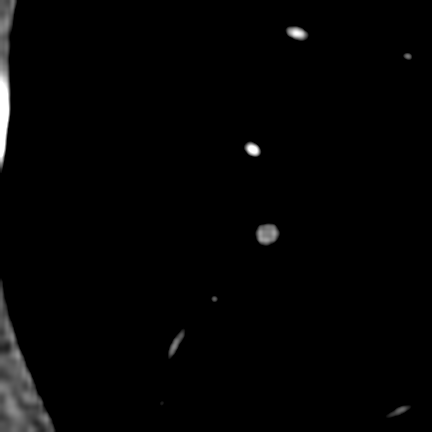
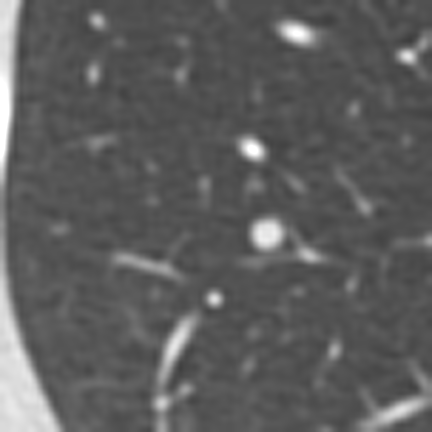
CT of the chest, several views of one nodule.
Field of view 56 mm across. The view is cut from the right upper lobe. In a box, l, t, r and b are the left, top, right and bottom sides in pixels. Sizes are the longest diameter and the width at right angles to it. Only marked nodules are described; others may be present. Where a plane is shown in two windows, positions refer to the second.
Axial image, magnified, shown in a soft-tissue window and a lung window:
This slice shows a nodule of about 5 mm in the right upper lobe, surrounded by aerated lung. Position: l=250, t=216, r=289, b=254.
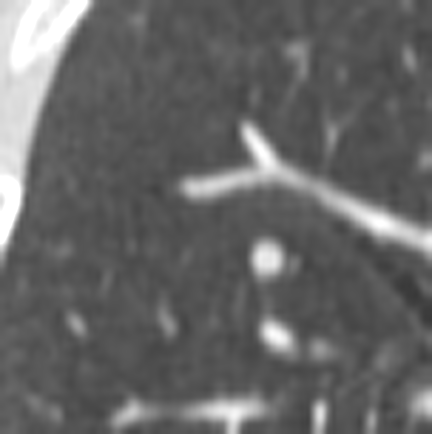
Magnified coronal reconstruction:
There is a nodule in the right upper lobe, measuring about 5 mm. Location on the image: l=254, t=240, r=288, b=278.
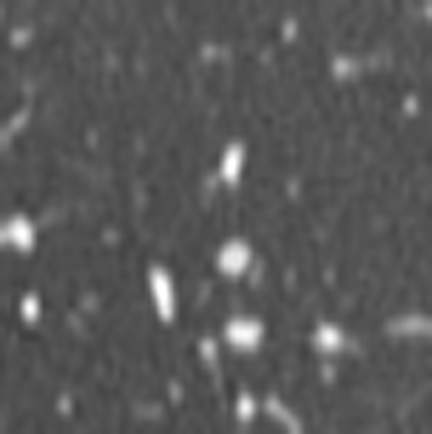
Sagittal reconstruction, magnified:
This plane shows a nodule of about 6 mm in the right upper lobe. Position: l=218, t=240, r=256, b=278.
Impression: Nodule in the right upper lobe. It measures 5 mm on its widest slice and 5 mm from top to bottom, volume about 70 mm³.